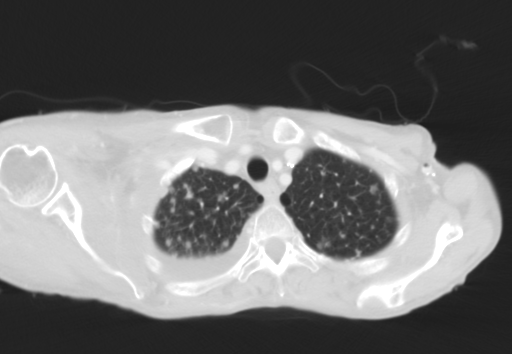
Chest CT, series of six axial images, cranial to caudal, lung window (level -450, width 1500 HU).
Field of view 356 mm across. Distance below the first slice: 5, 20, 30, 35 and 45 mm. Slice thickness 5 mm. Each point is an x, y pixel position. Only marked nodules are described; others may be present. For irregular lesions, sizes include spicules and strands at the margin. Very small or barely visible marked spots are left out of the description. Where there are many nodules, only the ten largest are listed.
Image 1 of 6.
This slice shows many nodules. (1) Nodule, 6 by 4 mm, in the apical zone of the right lung, against the costal pleura, at (156, 224). (2) 7 by 5 mm nodule in the apical zone of the right lung, posteriorly, at (169, 242). (3) 6 mm nodule in the apical zone of the right lung, anterior, at (172, 190). (4) Irregular nodule or cluster of touching nodules, 14 by 7 mm, in the right apical zone, anterior, subpleural, at (190, 194). (5) 6 mm nodule in the right apical lung, posterior, at (188, 245). (6) 9 by 4 mm nodule in the apical zone of the right lung, at (221, 196). (7) Lesion, 6 mm, in the apical zone of the right lung, at (225, 244). (8) Nodule, 12 by 10 mm, in the apical zone of the left lung, posterior, subpleural, at (324, 243). (9) Nodule, 6 by 4 mm, in the left apical zone, posteriorly, against the costal pleura, at (359, 253). (10) Nodule, 7 mm, in the left apical zone, at (373, 189).
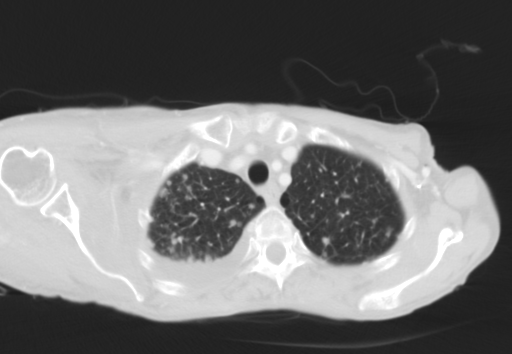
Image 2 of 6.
Numerous pulmonary nodules are seen on this slice. (1) Irregular nodule or cluster of touching nodules, 9 mm, in the right apical zone, anterior, abutting the pleura, at (164, 193). (2) Cluster of touching nodules or irregular nodule, 19 by 16 mm, in the right apical zone, posterior, against the costal pleura, at (180, 239). (3) 6 mm nodule in the apical zone of the right lung, anterior, peripheral, at (185, 177). (4) 5 mm nodule in the apical zone of the right lung, anteriorly, at (187, 198). (5) Cluster of touching nodules or irregular nodule, 20 by 12 mm, in the right apical zone, posterior, abutting the pleura, at (191, 258). (6) Nodule, 9 by 7 mm, in the right upper zone, at (234, 222). (7) 5 mm nodule in the apical zone of the right lung, at (251, 206). (8) Nodule, 7 mm, in the apical zone of the left lung, posterior, at (325, 240). (9) Nodule, 6 by 4 mm, in the left apical lung, posterior, at (324, 254). (10) 6 by 4 mm nodule in the left upper zone, posterior, subpleural, at (387, 235).
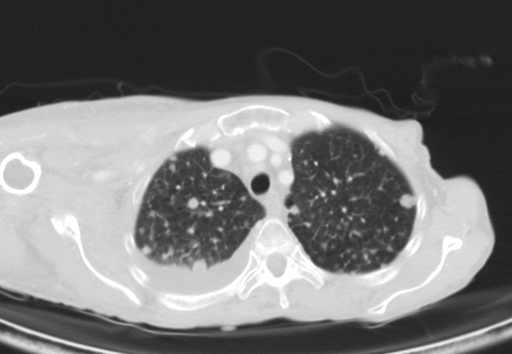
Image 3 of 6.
This slice shows many nodules. (1) 7 mm nodule in the right upper zone, posterior, subpleural, at (142, 231). (2) 9 by 7 mm nodule in the right upper lung, posterior, against the costal pleura, at (146, 249). (3) 9 by 6 mm cluster of touching nodules or irregular nodule in the upper zone of the right lung, at (153, 212). (4) 13 by 6 mm nodule in the right upper lung, posterior, abutting the pleura, at (171, 252). (5) Nodule, 7 by 4 mm, in the right upper zone, anteriorly, abutting the pleura, at (172, 166). (6) Nodule, 8 mm, in the right upper zone, surrounded by aerated lung, at (193, 203). (7) 11 by 9 mm nodule in the right upper zone, posterior, against the costal pleura, at (200, 265). (8) Nodule, 6 mm, in the right upper zone, away from the chest wall, at (210, 213). (9) Nodule, 7 mm, in the upper zone of the left lung, at (294, 210). (10) 12 by 11 mm nodule in the left upper zone, against the costal pleura, at (407, 201).
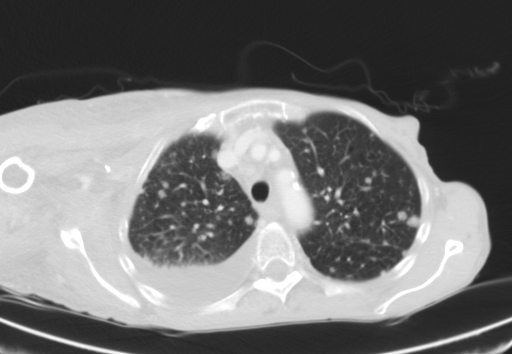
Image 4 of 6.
This slice shows many nodules. (1) 6 by 4 mm nodule in the right upper zone, at (162, 193). (2) 5 mm nodule in the right upper zone, at (166, 184). (3) Nodule, 6 by 4 mm, in the upper zone of the right lung, posterior, at (203, 238). (4) 10 by 7 mm nodule in the right upper zone, anteriorly, abutting the mediastinal or hilar structures, at (214, 154). (5) Nodule, 11 by 7 mm, in the upper zone of the right lung, anteriorly, against the mediastinum or hilum, at (223, 176). (6) Nodule, 8 mm, in the right upper lung, against the mediastinum or hilum, at (249, 219). (7) Nodule, 5 mm, in the left upper zone, away from the chest wall, at (367, 179). (8) Nodule, 5 mm, in the left upper lung, surrounded by aerated lung, at (374, 173). (9) 9 by 7 mm nodule in the left upper lung, abutting the pleura, at (402, 215). (10) Nodule, 10 by 8 mm, in the left upper lung, abutting the pleura, at (414, 222).
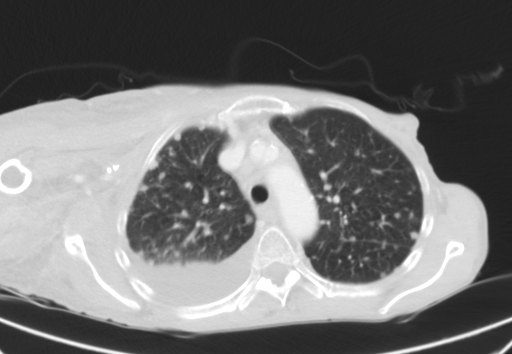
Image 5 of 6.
Numerous pulmonary nodules are seen on this slice. (1) 10 by 5 mm nodule in the right upper lung, at (155, 165). (2) Nodule, 6 by 4 mm, in the upper zone of the right lung, posteriorly, close to the pleura, at (155, 250). (3) 6 mm nodule in the right upper lung, anterior, close to the pleura, at (171, 152). (4) Nodule, 8 by 5 mm, in the upper zone of the right lung, posterior, surrounded by aerated lung, at (177, 226). (5) Nodule, 8 by 5 mm, in the upper zone of the right lung, anteriorly, abutting the pleura, at (178, 138). (6) Nodule, 6 mm, in the upper zone of the right lung, surrounded by aerated lung, at (185, 214). (7) Nodule, 11 by 8 mm, in the right upper zone, against the mediastinum or hilum, at (249, 218). (8) Nodule, 5 mm, in the left upper lung, at (397, 216). (9) 9 by 6 mm irregular nodule or cluster of touching nodules in the left upper lung, at (412, 214). (10) 6 mm nodule in the upper zone of the left lung, posterior, in contact with the chest wall pleura, at (414, 236).
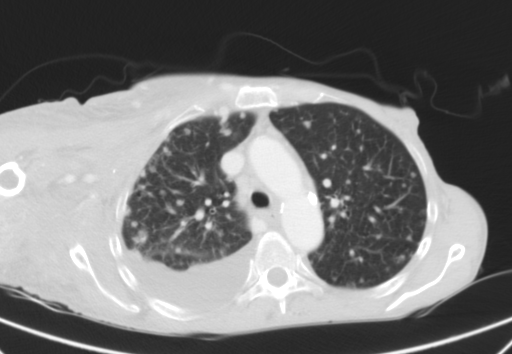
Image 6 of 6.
Numerous pulmonary nodules are seen on this slice. (1) Nodule, 9 by 4 mm, in the right upper zone, abutting the pleura, at (128, 213). (2) Nodule, 6 mm, in the right upper zone, in contact with the chest wall pleura, at (135, 224). (3) Nodule, 12 by 9 mm, in the right upper lung, posterior, close to the pleura, at (142, 237). (4) 7 mm nodule in the right upper lung, at (153, 169). (5) 9 by 6 mm nodule in the right upper lung, anteriorly, subpleural, at (166, 150). (6) Nodule, 6 mm, in the upper zone of the right lung, away from the chest wall, at (180, 203). (7) 6 mm nodule in the upper zone of the right lung, anterior, peripheral, at (188, 132). (8) 14 by 9 mm nodule in the right upper lung, anteriorly, at (225, 130). (9) Nodule, 7 mm, in the upper zone of the left lung, anteriorly, at (307, 124). (10) 7 by 4 mm nodule in the upper zone of the left lung, posteriorly, at (402, 257).
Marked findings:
These slices show multiple nodules in both lungs.